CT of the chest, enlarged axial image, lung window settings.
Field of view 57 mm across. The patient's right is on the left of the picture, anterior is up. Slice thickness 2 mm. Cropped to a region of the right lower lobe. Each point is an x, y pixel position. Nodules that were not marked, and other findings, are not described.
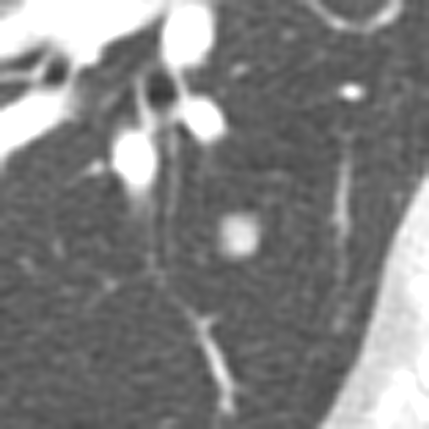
{"findings": "There is a solid nodule in the right lower lobe, measuring about 0.7 x 0.6 cm.", "position": "(240, 235)."}